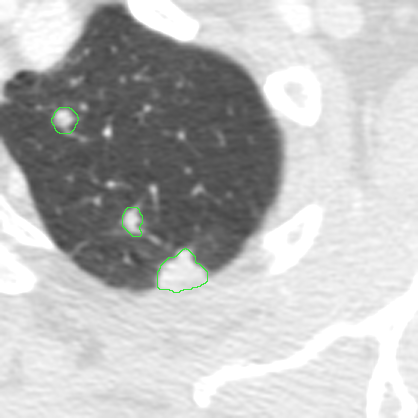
Thoracic CT, axial image, magnified, lung window settings.
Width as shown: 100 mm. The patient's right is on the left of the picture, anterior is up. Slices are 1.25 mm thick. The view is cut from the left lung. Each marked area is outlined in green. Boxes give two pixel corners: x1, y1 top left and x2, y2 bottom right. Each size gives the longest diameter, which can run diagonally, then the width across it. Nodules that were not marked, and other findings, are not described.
Description: There are three pulmonary nodules on this slice. (1) 0.6 x 0.6 cm pulmonary nodule in the left lung, within x1=53 y1=109 x2=76 y2=131. (2) Solid pulmonary nodule, 0.6 x 0.4 cm, in the left lung, within x1=124 y1=209 x2=140 y2=234. (3) 1.2 x 0.9 cm solid pulmonary nodule in the left lung, within x1=159 y1=250 x2=205 y2=290.
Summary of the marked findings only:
Three pulmonary nodules, the largest 1.2 cm on this slice.